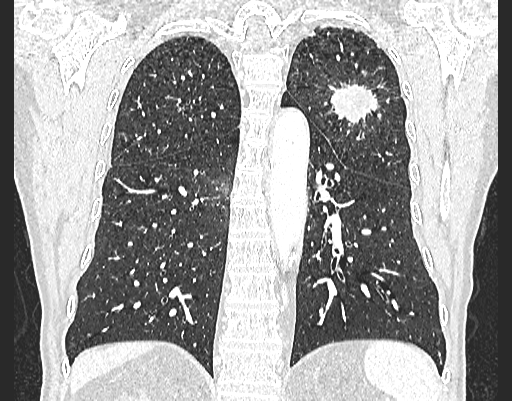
CT of the chest, contrast-enhanced, coronal reconstruction, lung window.
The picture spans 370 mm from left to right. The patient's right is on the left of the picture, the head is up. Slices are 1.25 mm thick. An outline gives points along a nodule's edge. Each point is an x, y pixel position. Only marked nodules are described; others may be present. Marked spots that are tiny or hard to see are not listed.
On this image: This plane shows a solid mass of about 3.4 x 2.8 cm in the left upper lung. It is of uniform soft-tissue density and hides the vessels within it. Its outline runs through (357, 85) (335, 90) (331, 99) (339, 118) (348, 118) (350, 123) (365, 118) (367, 113) (376, 108) (377, 103) (370, 90) (359, 88).
IMPRESSION: Solid mass in the upper zone of the left lung, 3.4 cm.